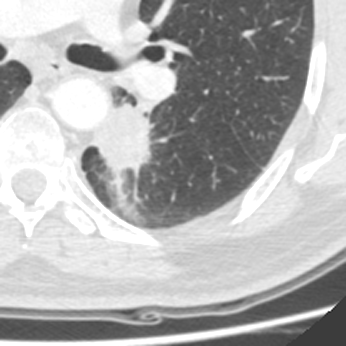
Chest CT, axial image, magnified, lung window (level -600, width 1600 HU).
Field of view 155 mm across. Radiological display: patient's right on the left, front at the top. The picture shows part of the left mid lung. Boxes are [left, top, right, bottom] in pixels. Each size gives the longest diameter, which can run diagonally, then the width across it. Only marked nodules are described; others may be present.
Description: There is a solid mass in the left mid lung, against the mediastinum or hilum, measuring about 30 by 27 mm. It is dense throughout, with no ground-glass part. Its bounding box is [93, 105, 149, 169].